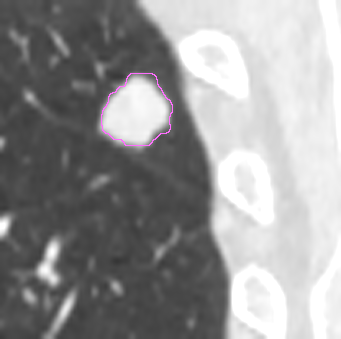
Chest CT, magnified coronal reformatted image, lung window.
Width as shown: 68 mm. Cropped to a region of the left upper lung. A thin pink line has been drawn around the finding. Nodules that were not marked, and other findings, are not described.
Findings: This plane shows a solid nodule of about 14 by 13 mm in the left upper lung. It is dense throughout, with no ground-glass part.
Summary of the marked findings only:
Solid nodule in the left upper zone, 14 mm.